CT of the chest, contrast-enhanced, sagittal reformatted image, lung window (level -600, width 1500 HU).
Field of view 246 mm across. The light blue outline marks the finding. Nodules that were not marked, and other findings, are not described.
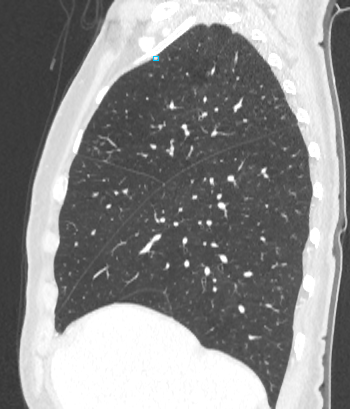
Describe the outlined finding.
Nodule in the lung, anterior, about 3 mm.